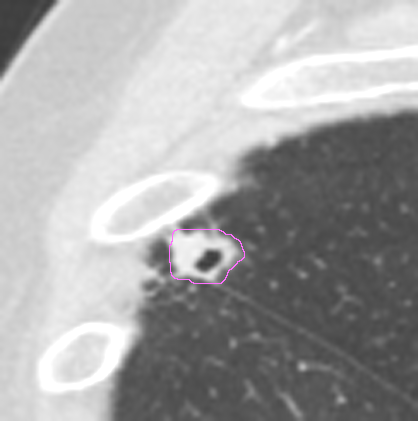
Chest CT, enlarged sagittal reformat, lung window (level -600, width 1600 HU).
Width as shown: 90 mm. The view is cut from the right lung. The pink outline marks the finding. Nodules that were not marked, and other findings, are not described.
Lesion in the right lung, about 1.6 x 1.3 cm.